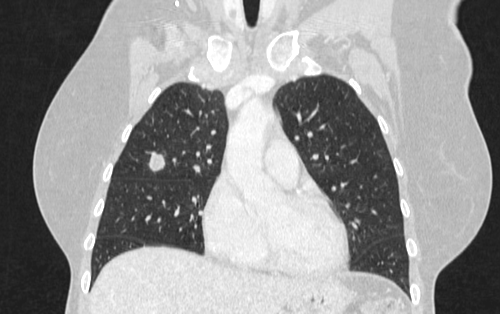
Chest CT with intravenous contrast, coronal reformatted image, lung window.
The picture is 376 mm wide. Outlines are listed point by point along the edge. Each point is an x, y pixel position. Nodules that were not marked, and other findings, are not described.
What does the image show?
There is a solid nodule in the right mid zone, measuring about 15 by 13 mm.
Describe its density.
It is dense throughout, with no ground-glass part.
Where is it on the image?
Its edge follows 152,154 152,157 150,159 150,168 153,171 162,169 165,165 165,161 162,154.